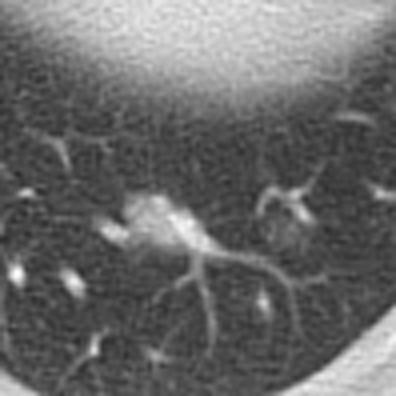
CT of the chest, axial image, magnified, lung window settings.
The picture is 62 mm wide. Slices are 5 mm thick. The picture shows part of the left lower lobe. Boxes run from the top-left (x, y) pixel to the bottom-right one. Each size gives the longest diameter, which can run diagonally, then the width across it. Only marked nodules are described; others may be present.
Solid lung nodule in the left lower lobe, about 10 x 7 mm. It lies within (132, 196) to (191, 251).